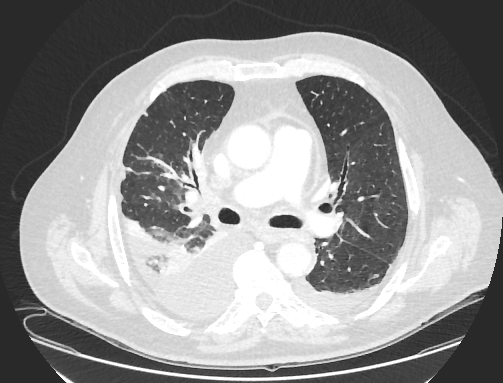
Thoracic CT with intravenous contrast, series of five axial images, cranial to caudal, lung window (level -550, width 1400 HU).
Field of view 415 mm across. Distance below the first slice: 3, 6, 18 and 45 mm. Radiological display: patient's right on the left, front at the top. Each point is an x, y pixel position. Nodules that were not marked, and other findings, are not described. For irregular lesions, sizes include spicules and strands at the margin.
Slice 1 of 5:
A solid mass is seen in the right lung, posteriorly; it measures about 26 x 23 mm on this slice. Position: (180, 259).
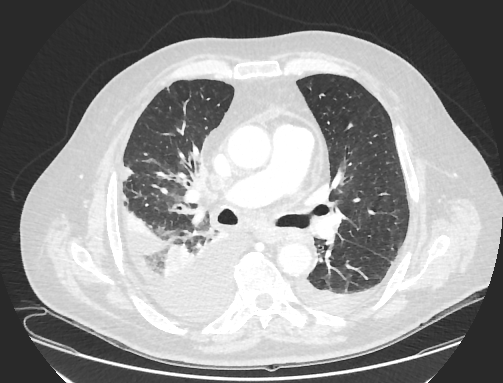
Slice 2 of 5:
At this level it is about 32 x 20 mm. Location on the image: (178, 257).
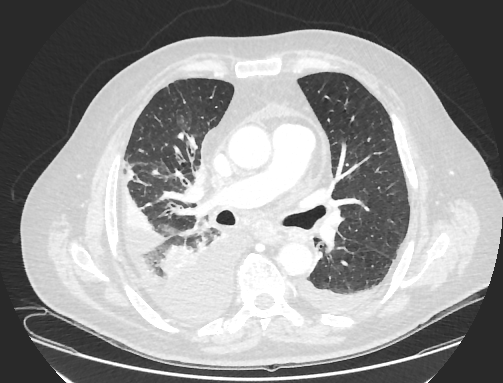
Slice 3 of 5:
About 33 x 24 mm here. It is of uniform soft-tissue density and hides the vessels within it. It lies at (178, 256).
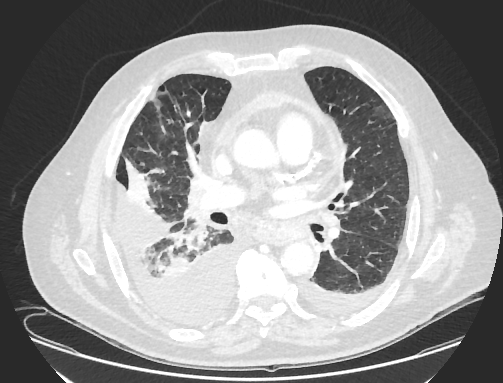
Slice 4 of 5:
At this level it is about 24 x 15 mm. It is larger on the slices above. Location on the image: (180, 265).
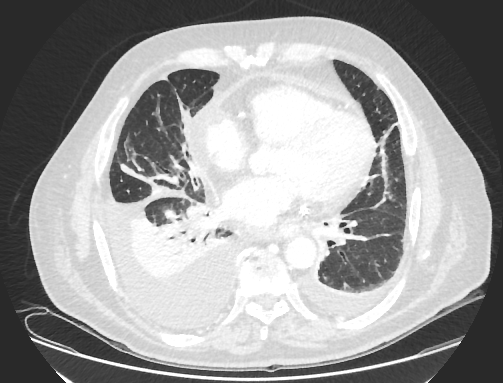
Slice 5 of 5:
No nodule is recorded at this level.
Impression: Solid mass in the right lung, up to 33 mm on these images.